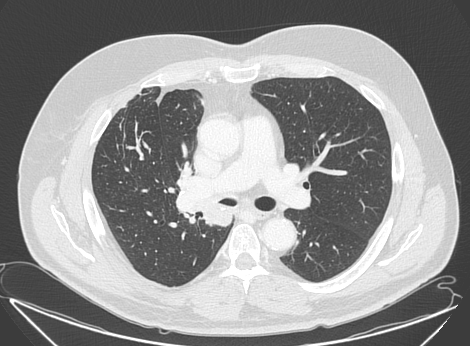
Thoracic CT with intravenous contrast, four axial slices from top to bottom, lung window (level -600, width 1600 HU).
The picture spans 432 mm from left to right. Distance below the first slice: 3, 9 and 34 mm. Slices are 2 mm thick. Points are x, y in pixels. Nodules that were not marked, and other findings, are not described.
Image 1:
Solid mass in the right mid lung, against the mediastinum or hilum, about 2.9 x 2.1 cm. It lies at (213, 216).
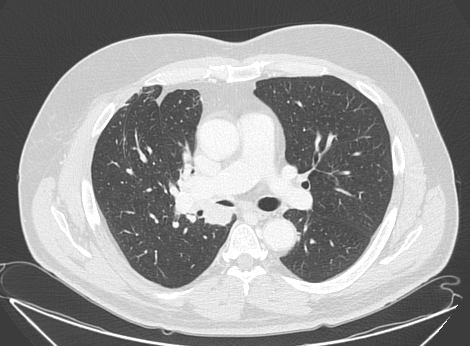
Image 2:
At this level it is about 2.8 x 2.0 cm. It is of uniform soft-tissue density and hides the vessels within it. Position: (215, 215).
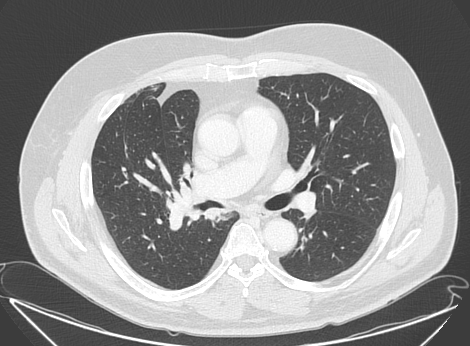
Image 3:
It measures about 2.4 x 1.1 cm on this slice. It is larger on the slices above. Location on the image: (212, 214).
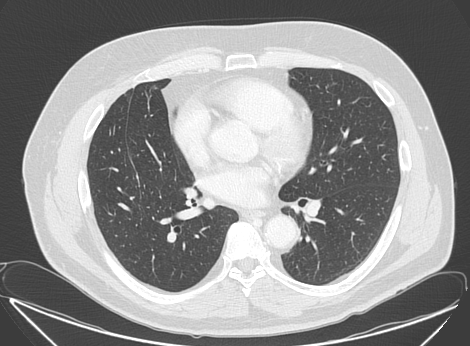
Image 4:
No marked nodule on this slice.
Impression: Solid mass in the right mid lung, up to 2.9 cm on these images.